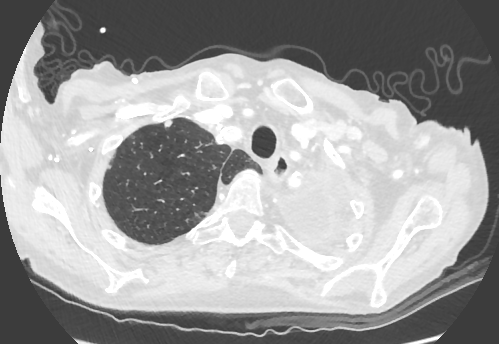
CT of the chest with intravenous contrast, whole-chest slice followed by magnified views.
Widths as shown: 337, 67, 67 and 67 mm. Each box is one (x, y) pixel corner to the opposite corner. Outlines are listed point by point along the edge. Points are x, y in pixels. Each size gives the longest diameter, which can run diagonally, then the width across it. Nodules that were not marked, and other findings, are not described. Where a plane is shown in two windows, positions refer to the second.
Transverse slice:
A nodule is seen in the right lung, anteriorly, against the costal pleura; it measures about 0.6 x 0.5 cm on this slice. It lies within (165, 120) to (172, 126).
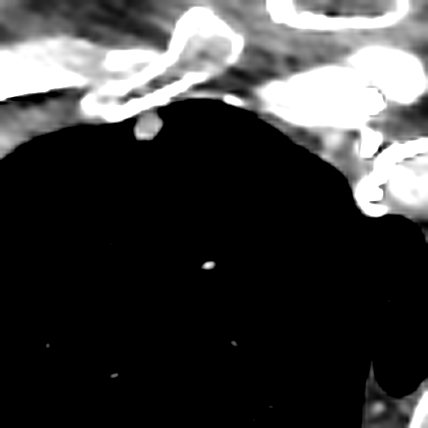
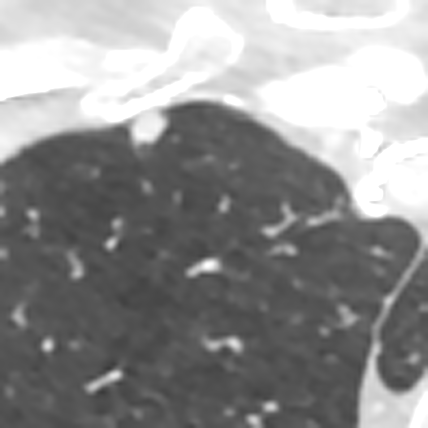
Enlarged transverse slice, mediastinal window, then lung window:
There is a nodule in the right lung, in contact with the chest wall pleura, measuring about 0.6 x 0.5 cm. Position: (134, 112) to (168, 142).
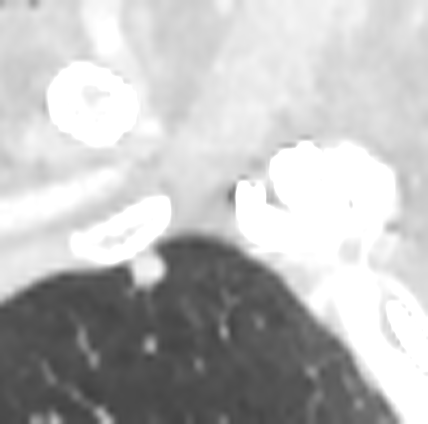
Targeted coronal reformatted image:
A nodule is seen in the right lung; it measures about 0.6 x 0.5 cm on this plane. Its outline runs through 142,256 136,279 142,287 155,287 166,277 166,265 160,256.
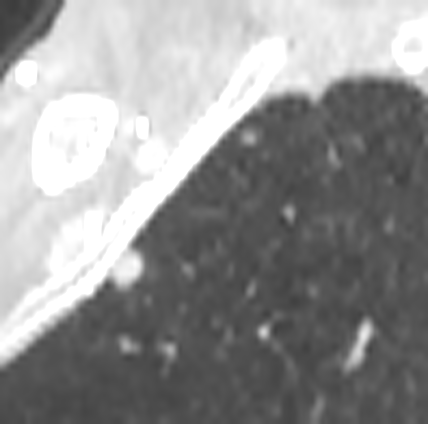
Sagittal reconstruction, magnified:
There is a nodule in the right lung, measuring about 0.6 x 0.4 cm. Location on the image: (113, 256) to (143, 287).
Summary: Nodule in the right lung. It measures 0.6 x 0.5 cm on its widest slice and 5 mm from top to bottom, volume about 86 mm³.